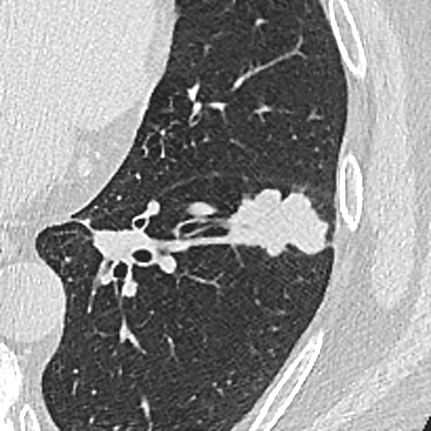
CT of the lungs, magnified axial image, lung window.
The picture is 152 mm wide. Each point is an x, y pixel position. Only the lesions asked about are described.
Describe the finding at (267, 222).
Solid mass, about 36 by 25 mm. It is dense throughout, with no ground-glass part.